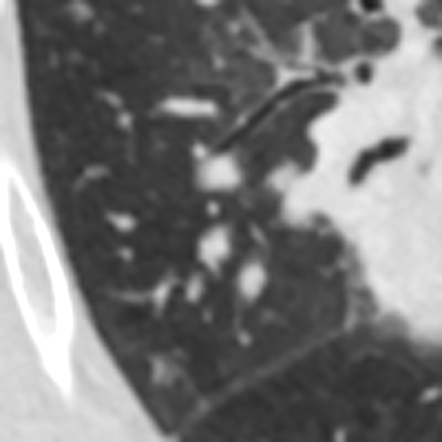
CT of the lungs, axial image, magnified, lung window (level -450, width 1500 HU).
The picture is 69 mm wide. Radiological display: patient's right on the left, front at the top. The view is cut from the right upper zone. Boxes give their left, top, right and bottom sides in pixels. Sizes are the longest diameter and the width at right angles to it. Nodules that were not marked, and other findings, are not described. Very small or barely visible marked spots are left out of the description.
Findings: This slice shows at least two nodules. (1) Solid pulmonary nodule, 0.6 x 0.5 cm, in the right upper zone, away from the chest wall, within left=199, top=239, right=229, bottom=277. (2) Pulmonary nodule, 0.6 x 0.4 cm, in the right lung, surrounded by aerated lung, within left=243, top=265, right=264, bottom=300.
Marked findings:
Multiple pulmonary nodules, up to 0.6 cm here.